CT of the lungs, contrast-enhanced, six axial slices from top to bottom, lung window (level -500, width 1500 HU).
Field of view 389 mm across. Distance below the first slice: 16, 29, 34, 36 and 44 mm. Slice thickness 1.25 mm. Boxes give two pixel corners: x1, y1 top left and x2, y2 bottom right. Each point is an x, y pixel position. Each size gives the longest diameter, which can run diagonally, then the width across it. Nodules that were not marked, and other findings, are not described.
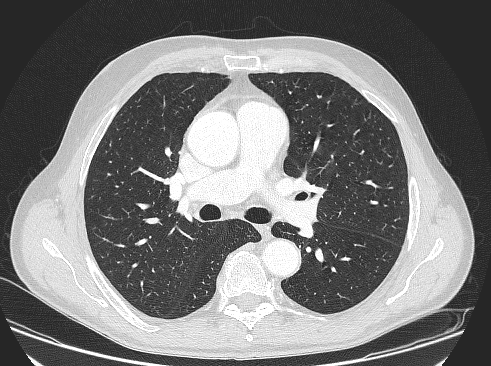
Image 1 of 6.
No nodule is recorded at this level.
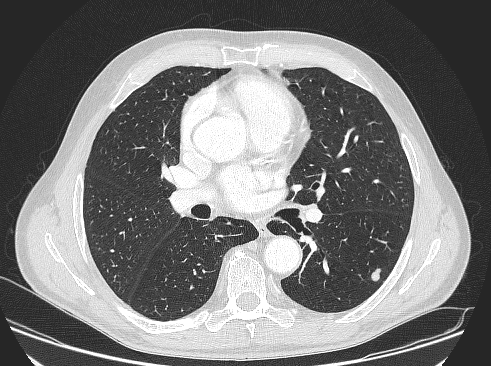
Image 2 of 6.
A solid nodule is seen in the mid zone of the left lung, posterior, subpleural; it measures about 11 by 8 mm on this slice. Position: x1=370 y1=269 x2=380 y2=281.
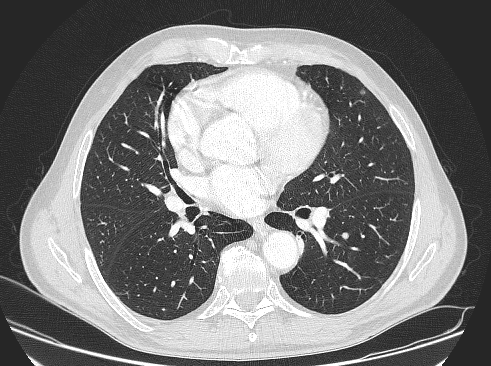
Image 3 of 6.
Solid nodule in the left mid lung, anteriorly, about 4 mm. It is larger on the slices below. It lies at (363, 92).
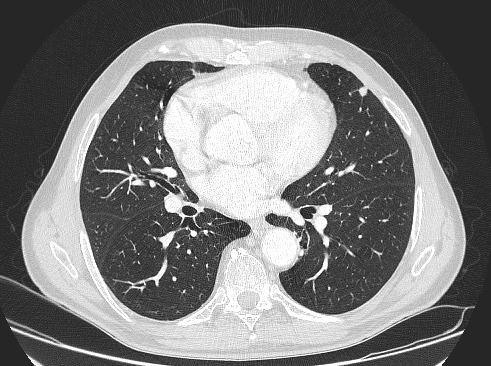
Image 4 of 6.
This slice shows a solid nodule of about 8 mm in the left mid lung, anteriorly, in contact with the chest wall pleura. Its bounding box is x1=359 y1=87 x2=367 y2=96.
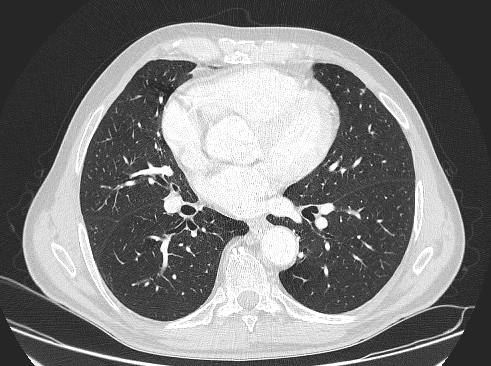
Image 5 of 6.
Solid nodule in the left mid lung, anteriorly, about 3 mm. It is larger on the slices above. It lies at (365, 89).
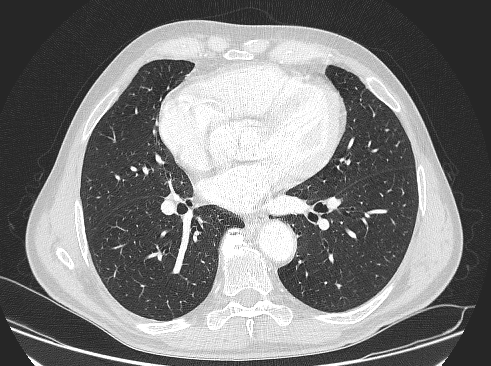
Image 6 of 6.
No nodule is marked on this slice.
IMPRESSION: These slices show two nodules in the left lung.